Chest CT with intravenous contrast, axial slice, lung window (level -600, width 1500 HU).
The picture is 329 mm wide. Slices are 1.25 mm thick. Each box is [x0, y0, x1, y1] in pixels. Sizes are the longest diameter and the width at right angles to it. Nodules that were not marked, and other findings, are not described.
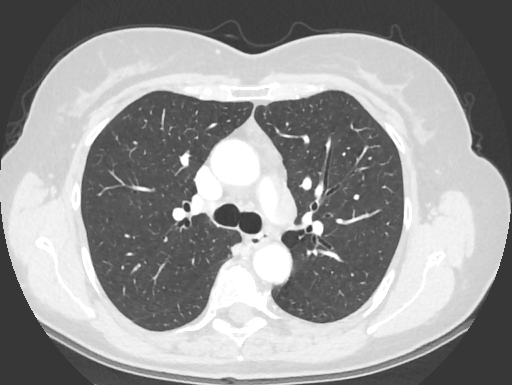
Description: Solid lesion in the lung, about 9 x 5 mm. Location on the image: [231, 243, 240, 255].